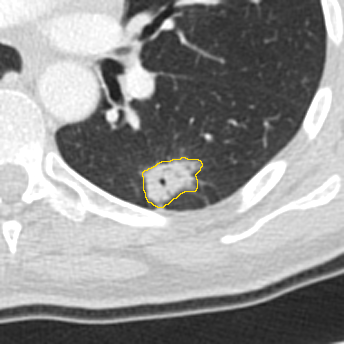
Chest CT, axial slice, magnified, lung window settings.
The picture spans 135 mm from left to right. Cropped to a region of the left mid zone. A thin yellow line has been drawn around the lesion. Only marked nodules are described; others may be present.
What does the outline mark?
This slice shows a solid pulmonary nodule of about 25 by 17 mm in the left mid zone.